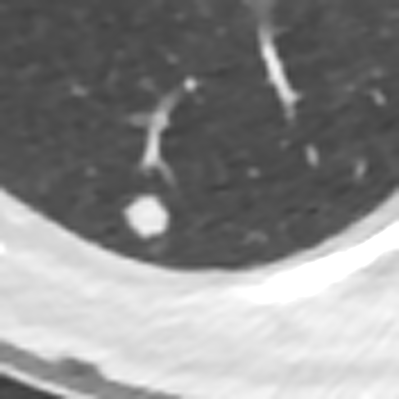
Chest CT, targeted axial slice, lung window settings.
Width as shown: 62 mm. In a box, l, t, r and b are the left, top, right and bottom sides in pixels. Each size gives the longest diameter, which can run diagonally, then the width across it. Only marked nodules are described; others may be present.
Solid nodule in the lung, about 6 mm. Location on the image: l=132, t=200, r=162, b=230.